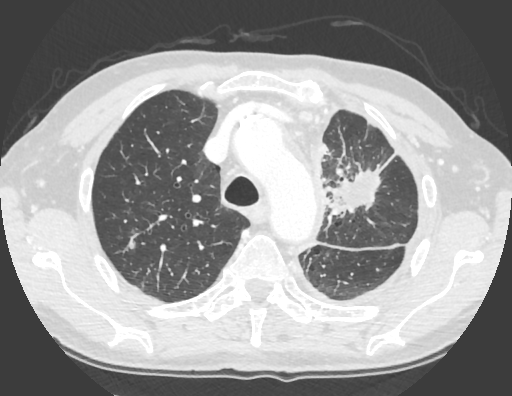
Thoracic CT, an overview slice, then enlarged views.
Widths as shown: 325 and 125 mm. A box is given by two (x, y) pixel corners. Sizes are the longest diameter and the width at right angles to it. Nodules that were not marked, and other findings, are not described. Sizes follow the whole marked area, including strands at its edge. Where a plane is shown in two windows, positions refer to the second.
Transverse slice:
Solid mass in the left upper lobe, about 39 x 23 mm. It lies within (333, 167)-(379, 212).
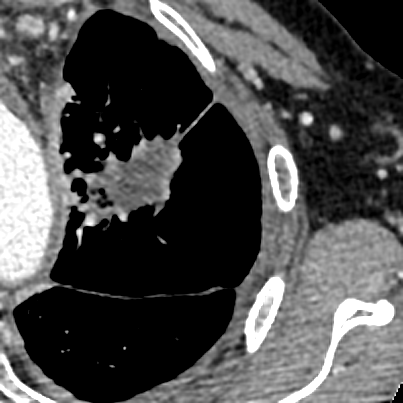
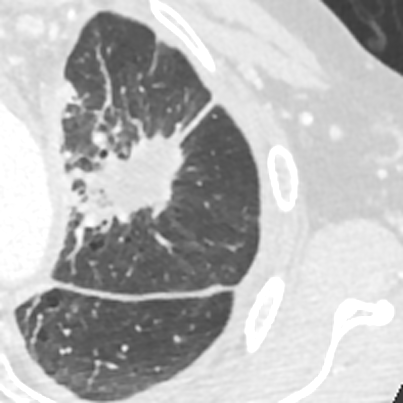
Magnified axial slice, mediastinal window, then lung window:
About 39 x 23 mm here. It is of soft-tissue attenuation, about 30 HU. Position: (86, 129)-(181, 221).
Impression: Solid mass in the left upper lobe, up to 39 mm on these images. A lung mass over 3 cm is treated as cancer until proven otherwise and usually needs PET/CT and tissue sampling.